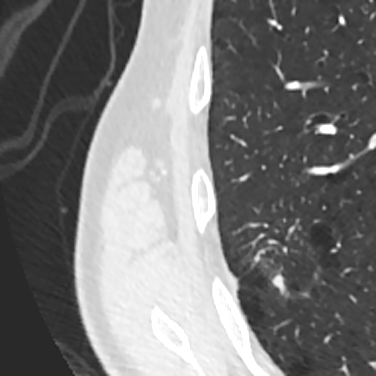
CT of the chest, eight enlarged axial slices from top to bottom, lung window settings.
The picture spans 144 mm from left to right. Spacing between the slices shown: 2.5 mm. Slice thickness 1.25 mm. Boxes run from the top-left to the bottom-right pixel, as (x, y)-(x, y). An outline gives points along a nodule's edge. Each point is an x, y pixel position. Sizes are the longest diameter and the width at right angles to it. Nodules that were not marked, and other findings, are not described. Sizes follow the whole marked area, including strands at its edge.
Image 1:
A solid nodule is seen in the lung; it measures about 8 by 4 mm on this slice. It lies within (274, 274)-(286, 294).
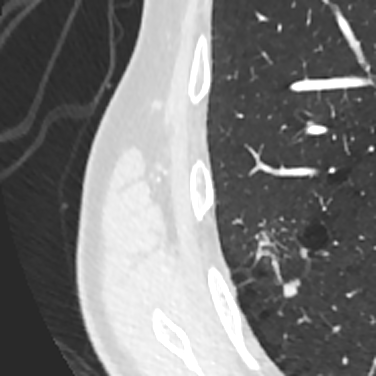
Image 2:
There are two pulmonary nodules on this slice. (1) 9 by 6 mm solid nodule, within (283, 280)-(300, 298). (2) 4 mm nodule, away from the chest wall, within (301, 248)-(308, 259).
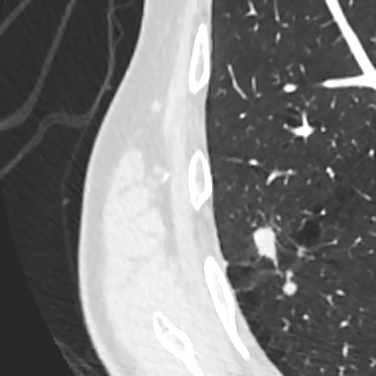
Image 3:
At least two nodules are seen on this slice. (1) 15 by 9 mm solid nodule, within (254, 226)-(277, 264). (2) Irregular nodule or cluster of touching nodules, 10 by 6 mm, within (284, 272)-(298, 296).
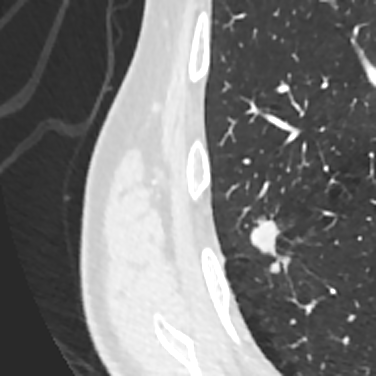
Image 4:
This slice shows a solid nodule of about 16 by 12 mm in the lung. It is dense throughout, with no ground-glass part. Its bounding box is (252, 219)-(280, 258).
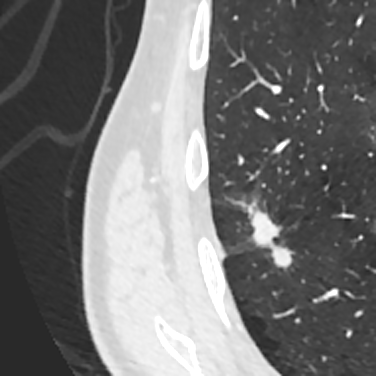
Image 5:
There is an irregular nodule or cluster of touching nodules in the lung, measuring about 28 by 12 mm. Its edge follows (250, 207) (248, 213) (252, 217) (256, 245) (270, 249) (277, 266) (285, 269) (291, 266) (291, 252) (271, 241) (278, 237) (282, 227) (274, 224) (267, 213) (258, 211) (255, 214).
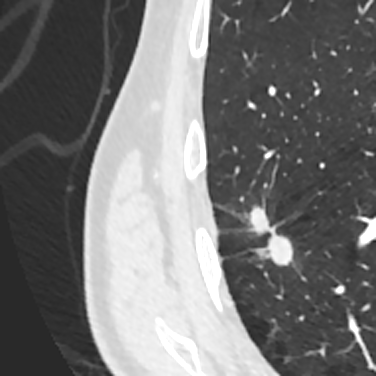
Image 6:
There are two pulmonary nodules on this slice. (1) Solid nodule, 12 by 8 mm, within (252, 206)-(271, 235). (2) 14 by 11 mm solid nodule, within (258, 234)-(292, 265).
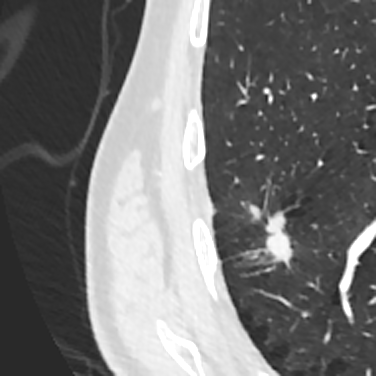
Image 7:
This slice shows two pulmonary nodules. (1) 6 by 4 mm solid nodule, within (252, 205)-(261, 219). (2) Solid nodule, 21 by 10 mm, within (266, 211)-(292, 265).
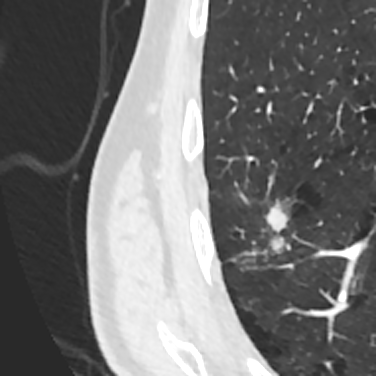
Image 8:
Two nodules are seen on this slice. (1) 12 by 9 mm solid nodule, within (266, 202)-(290, 233). (2) 7 mm solid nodule, within (270, 236)-(284, 254).
Conclusion: Multiple pulmonary nodules.